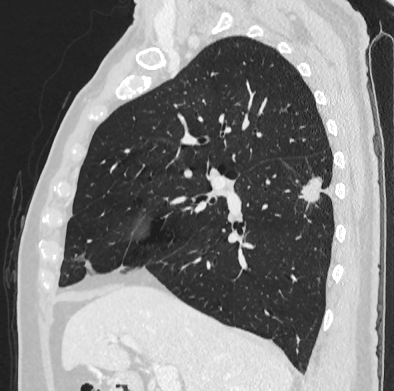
Thoracic CT, contrast-enhanced, sagittal reformatted image, lung window settings.
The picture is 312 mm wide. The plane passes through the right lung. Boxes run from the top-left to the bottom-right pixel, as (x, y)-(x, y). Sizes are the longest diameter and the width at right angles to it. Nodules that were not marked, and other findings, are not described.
Findings: Solid nodule in the right mid zone, posteriorly, about 22 x 16 mm. It is of uniform soft-tissue density and hides the vessels within it. Its bounding box is (302, 177)-(323, 201).